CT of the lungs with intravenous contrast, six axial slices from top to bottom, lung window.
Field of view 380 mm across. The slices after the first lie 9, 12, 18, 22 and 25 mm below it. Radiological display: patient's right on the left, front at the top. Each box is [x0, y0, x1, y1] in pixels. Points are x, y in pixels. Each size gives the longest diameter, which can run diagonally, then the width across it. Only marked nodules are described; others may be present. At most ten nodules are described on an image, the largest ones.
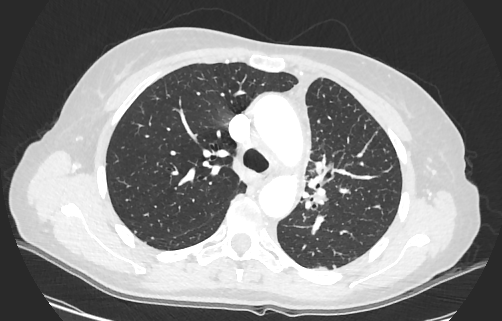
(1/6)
Three nodules are seen on this slice. (1) Nodule, 3 mm, in the upper zone of the right lung, posteriorly, against the costal pleura, at (135, 232). (2) Nodule, 3 mm, in the right upper zone, posterior, against the costal pleura, at (152, 238). (3) Nodule, 4 mm, in the upper zone of the left lung, posteriorly, in contact with the chest wall pleura, at (334, 266).
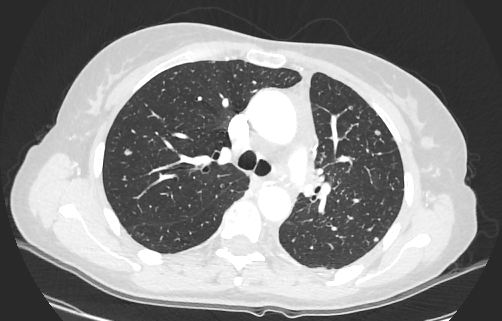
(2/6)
There are four pulmonary nodules on this slice. (1) 6 mm nodule in the right lung, surrounded by aerated lung, within [125, 149, 132, 155]. (2) Nodule, 4 mm, in the left lung, anterior, at (352, 108). (3) 6 mm nodule in the left lung, posteriorly, against the costal pleura, at (376, 239). (4) 6 mm nodule in the left lung, subpleural, within [375, 130, 381, 137].
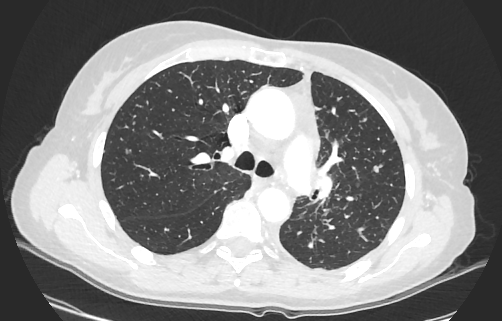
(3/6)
Three nodules are seen on this slice. (1) 4 mm nodule in the right lung, at (127, 151). (2) 3 mm nodule in the right lung, anteriorly, away from the chest wall, at (198, 87). (3) 6 by 4 mm nodule in the left lung, surrounded by aerated lung, at (376, 168).
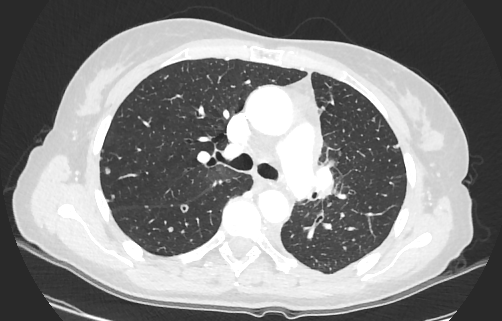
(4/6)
There are 11 pulmonary nodules on this slice. (1) Lesion, 7 by 5 mm, in the mid zone of the right lung, subpleural, within [105, 167, 111, 175]. (2) 4 mm nodule in the right mid lung, at (113, 196). (3) 3 mm nodule in the right mid lung, posteriorly, at (146, 206). (4) 5 mm nodule in the mid zone of the right lung, posterior, away from the chest wall, at (171, 229). (5) Nodule, 3 mm, in the right mid zone, posterior, surrounded by aerated lung, at (172, 205). (6) 3 mm nodule in the right mid zone, posterior, at (182, 232). (7) Nodule, 9 by 7 mm, in the mid zone of the right lung, posterior, surrounded by aerated lung, within [180, 203, 189, 214]. (8) Nodule, 5 mm, in the left mid zone, posteriorly, peripheral, at (345, 249). (9) Nodule, 4 mm, in the left mid zone, surrounded by aerated lung, at (370, 207). (10) 5 mm nodule in the mid zone of the left lung, in contact with the chest wall pleura, at (397, 146).
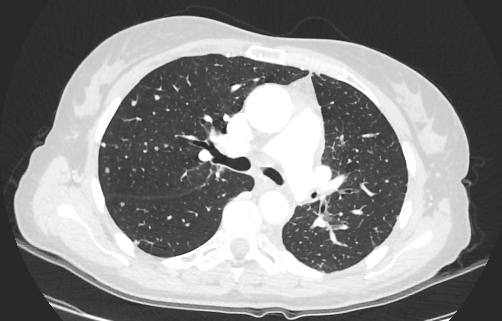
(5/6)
There are nine pulmonary nodules on this slice. (1) 5 mm nodule in the right mid zone, abutting the pleura, at (103, 145). (2) 6 by 4 mm lesion in the mid zone of the right lung, at (108, 169). (3) Nodule, 4 mm, in the right mid lung, posterior, subpleural, at (122, 204). (4) 6 by 4 mm nodule in the right mid zone, anteriorly, subpleural, within [131, 101, 137, 107]. (5) Nodule, 4 mm, in the right mid lung, posteriorly, at (136, 242). (6) Nodule, 4 mm, in the right mid lung, surrounded by aerated lung, at (154, 114). (7) Nodule, 5 mm, in the mid zone of the right lung, anterior, away from the chest wall, at (158, 98). (8) Nodule, 4 mm, in the right mid zone, away from the chest wall, at (156, 148). (9) Nodule, 4 mm, in the right mid zone, surrounded by aerated lung, at (166, 145).
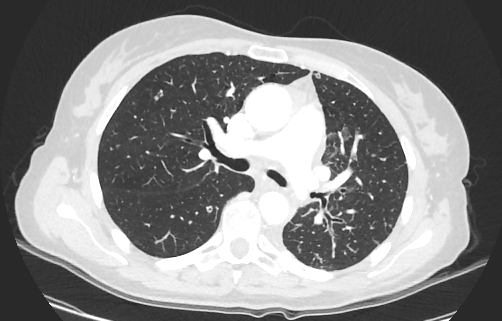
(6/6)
This slice shows three pulmonary nodules. (1) 4 mm nodule in the mid zone of the right lung, anteriorly, at (157, 99). (2) Nodule, 6 mm, in the right mid lung, posterior, within [207, 206, 213, 213]. (3) Nodule, 5 mm, in the left mid lung, anteriorly, in contact with the chest wall pleura, at (318, 76).
Impression: Multiple pulmonary nodules in both lungs.